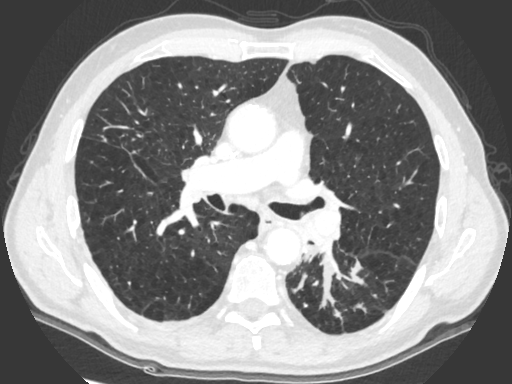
Thoracic CT, five axial slices from top to bottom, lung window (level -600, width 1500 HU).
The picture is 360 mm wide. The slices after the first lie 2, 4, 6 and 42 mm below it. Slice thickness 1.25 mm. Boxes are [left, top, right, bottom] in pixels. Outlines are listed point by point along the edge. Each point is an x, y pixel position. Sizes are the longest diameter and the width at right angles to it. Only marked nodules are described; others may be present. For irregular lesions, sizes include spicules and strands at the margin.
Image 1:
This slice shows at least two nodules. (1) 11 by 7 mm irregular nodule or cluster of touching nodules in the left mid zone, posterior, within [307, 246, 319, 257]. (2) Band-like opacity, 24 by 6 mm, in the left mid lung, posteriorly, within [325, 263, 333, 296].
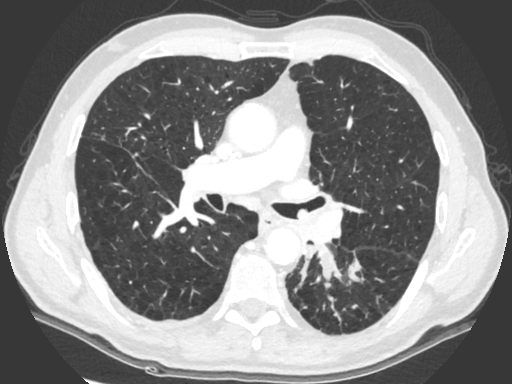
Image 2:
At least two nodules are seen on this slice. (1) Solid lesion, 10 by 8 mm, in the mid zone of the left lung, posteriorly, within [307, 245, 318, 257]. (2) Cluster of touching nodules or irregular nodule, 17 by 10 mm, in the left mid zone, posteriorly, within [320, 253, 332, 277].
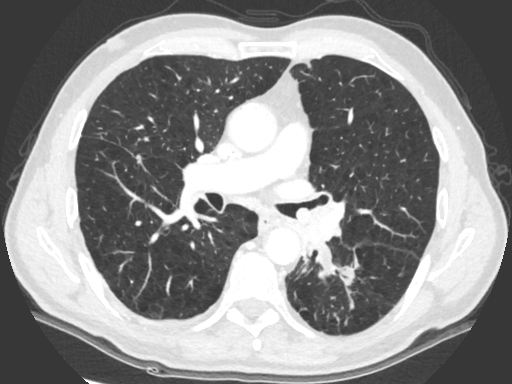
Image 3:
Solid lesion in the left mid zone, posterior, about 18 by 8 mm. Location on the image: [320, 248, 334, 272].
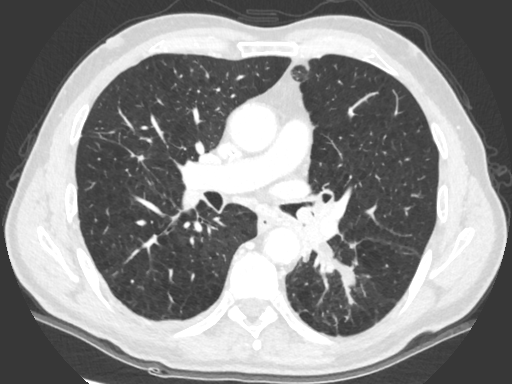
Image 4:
An elongated, band-like lesion is seen in the left mid lung, posterior; it measures about 36 by 9 mm on this slice. It is dense throughout, with no ground-glass part. Its outline runs through 321,243 320,249 326,255 328,260 341,273 343,282 346,285 350,285 353,282 354,278 349,269 333,261 328,246 325,243.
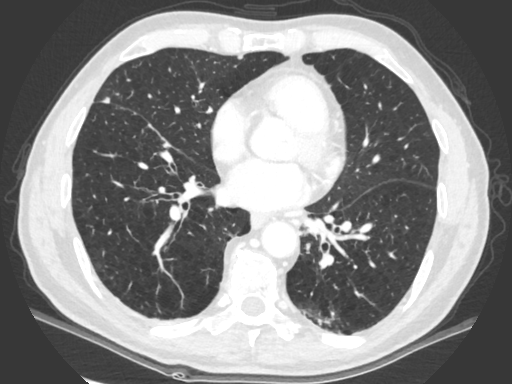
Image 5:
This slice shows a pulmonary nodule of about 3 mm in the right lung, anterior. It lies at (107, 101).
Impression: These slices show multiple lesions in both lungs.